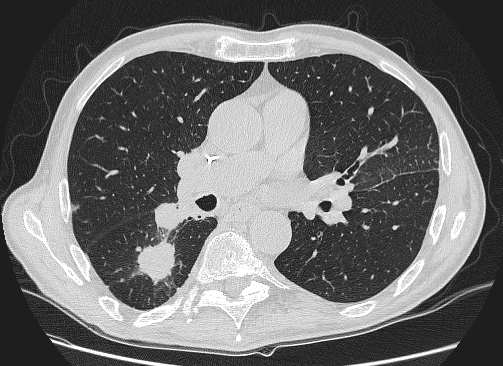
Chest CT, axial slice through the mid lungs, lung window settings.
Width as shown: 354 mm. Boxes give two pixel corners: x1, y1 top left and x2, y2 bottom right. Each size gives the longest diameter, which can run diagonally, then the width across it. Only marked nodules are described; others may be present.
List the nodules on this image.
There are three pulmonary lesions on this slice. (1) 0.6 x 0.6 cm nodule in the right mid zone, abutting the pleura, within x1=71 y1=203 x2=79 y2=211. (2) Solid mass, 3.3 x 2.6 cm, in the right mid lung, posteriorly, within x1=138 y1=239 x2=175 y2=284. (3) Solid nodule, 2.0 x 1.8 cm, in the right mid zone, posterior, within x1=155 y1=204 x2=178 y2=230.